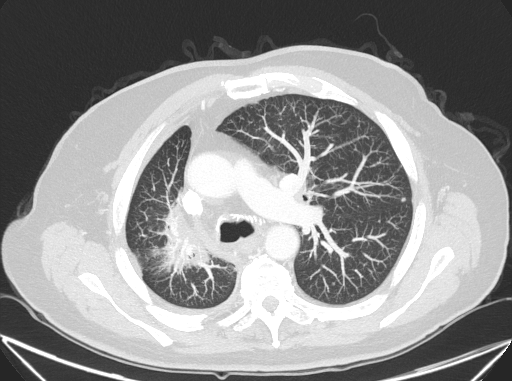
CT of the chest with intravenous contrast, axial MIP over 9 mm, lung window (level -500, width 1500 HU).
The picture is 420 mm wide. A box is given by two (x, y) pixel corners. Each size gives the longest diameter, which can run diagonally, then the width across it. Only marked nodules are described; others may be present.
Description: A nodule is seen in the left upper zone; it measures about 6 by 4 mm on this projection. Position: (400, 198)-(406, 202).
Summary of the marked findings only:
6 mm nodule in the left upper lung.